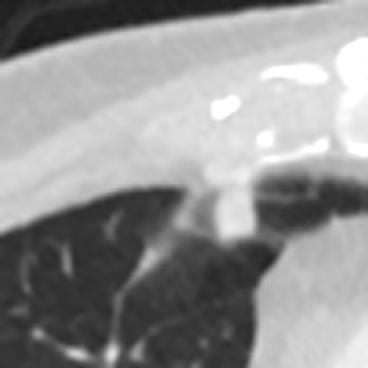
CT of the lungs, enlarged axial image, lung window settings.
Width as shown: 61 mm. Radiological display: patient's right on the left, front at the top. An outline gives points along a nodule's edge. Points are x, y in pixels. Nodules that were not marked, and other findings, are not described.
On this image: Oval solid nodule in the lung, about 1.0 x 0.7 cm. It is dense throughout, with no ground-glass part. Outline: 249,188 226,195 220,205 220,233 226,240 253,233.
Summary: Solid nodule in the lung, 1.0 cm.